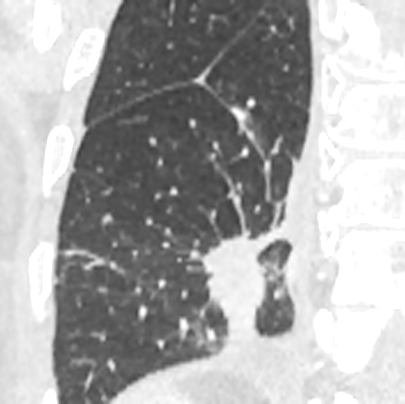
Thoracic CT, enlarged coronal reformatted image, lung window (level -600, width 1500 HU).
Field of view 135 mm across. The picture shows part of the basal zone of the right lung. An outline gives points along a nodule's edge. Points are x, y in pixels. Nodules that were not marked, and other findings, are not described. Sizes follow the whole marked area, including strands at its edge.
An irregularly shaped solid mass is seen in the right basal lung; it measures about 41 x 26 mm on this plane. Its outline runs through (315, 229) (289, 217) (268, 236) (233, 239) (208, 255) (208, 268) (213, 274) (212, 293) (234, 321) (252, 319) (264, 282) (257, 263) (258, 253) (290, 250) (296, 261) (311, 253).